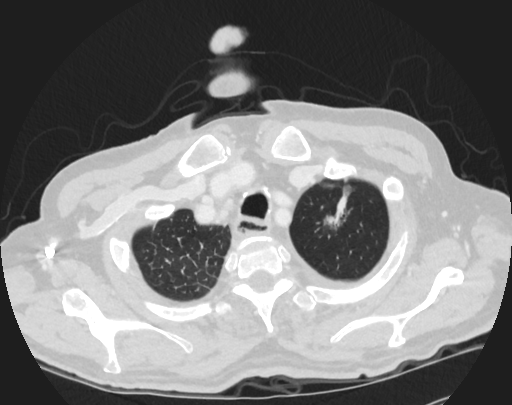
Chest CT, contrast-enhanced, series of seven axial images, cranial to caudal, lung window settings.
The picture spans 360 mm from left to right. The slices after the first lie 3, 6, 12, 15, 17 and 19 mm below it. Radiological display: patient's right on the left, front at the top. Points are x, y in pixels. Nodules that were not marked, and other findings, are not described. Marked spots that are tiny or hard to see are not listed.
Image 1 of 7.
Elongated opacity in the left upper lobe, about 2.0 x 0.5 cm. It is larger on the slices below. Location on the image: (342, 205).
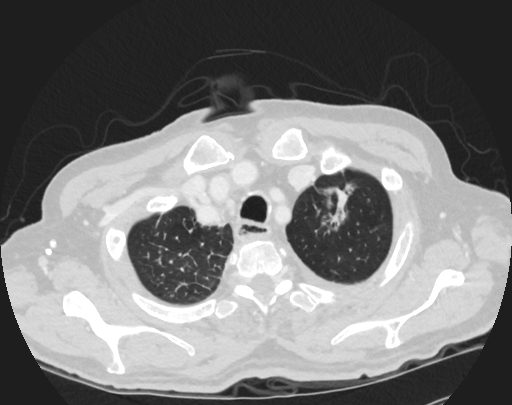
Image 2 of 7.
This slice shows a solid pulmonary nodule of about 1.4 x 0.7 cm in the left upper lobe. It is larger on the slices below. Position: (343, 198).
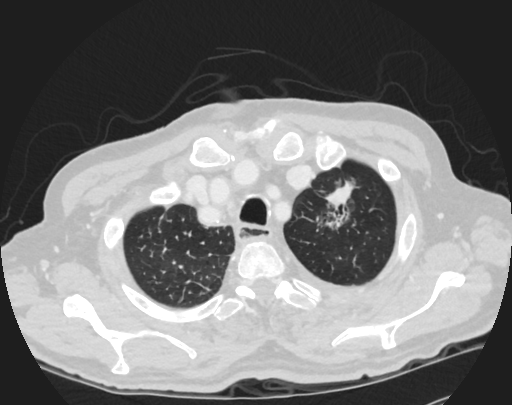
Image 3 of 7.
There is a solid pulmonary nodule in the left upper lobe, measuring about 1.9 x 1.4 cm. It is larger on the slices below. It lies at (339, 196).
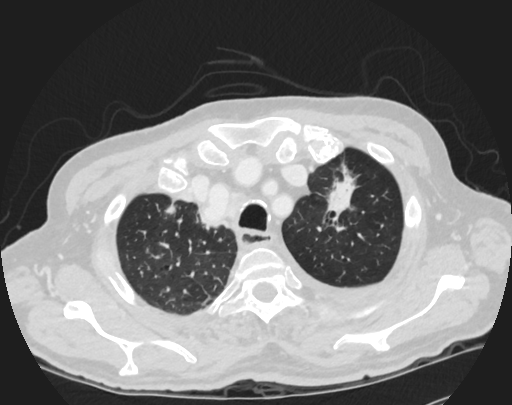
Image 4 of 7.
There is a solid lung mass in the left upper lobe, close to the pleura, measuring about 3.0 x 1.6 cm. It is of uniform soft-tissue density and hides the vessels within it. Position: (340, 199).
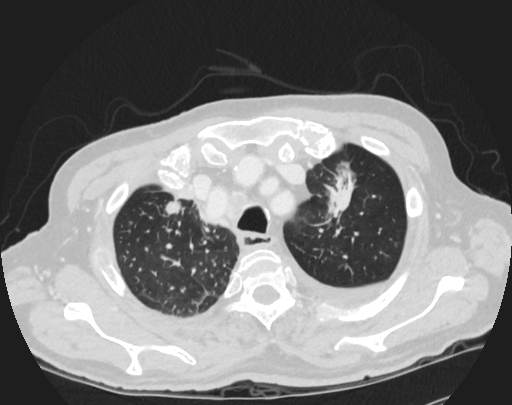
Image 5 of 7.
This slice shows a solid lung mass of about 3.6 x 1.5 cm in the left upper lobe, subpleural. It lies at (341, 197).
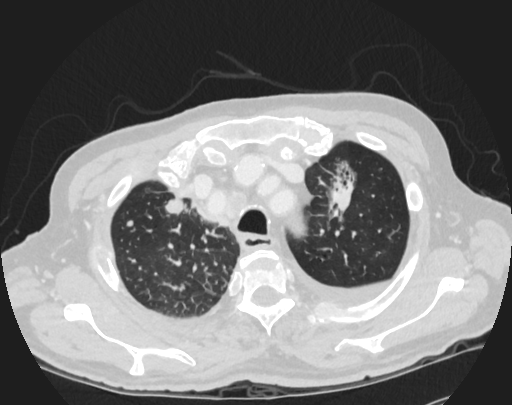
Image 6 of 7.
At least two nodules are seen on this slice. (1) Pulmonary nodule, 0.5 x 0.4 cm, in the upper zone of the right lung, at (131, 223). (2) 2.4 x 1.3 cm solid pulmonary nodule in the left upper lobe, at (343, 197).
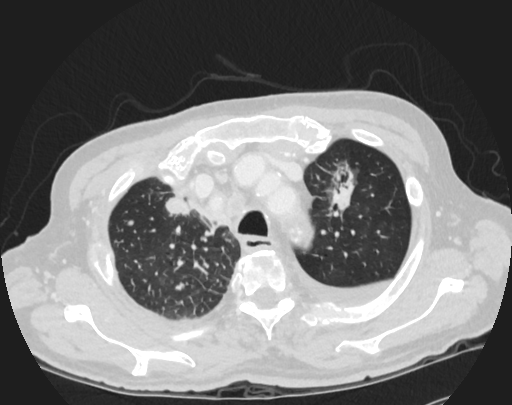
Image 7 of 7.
This slice shows at least two nodules. (1) Pulmonary nodule, 0.5 x 0.5 cm, in the right upper zone, at (131, 223). (2) Solid pulmonary nodule, 2.2 x 1.4 cm, in the left upper lobe, at (342, 197).
Summary: These slices show multiple lesions in both lungs.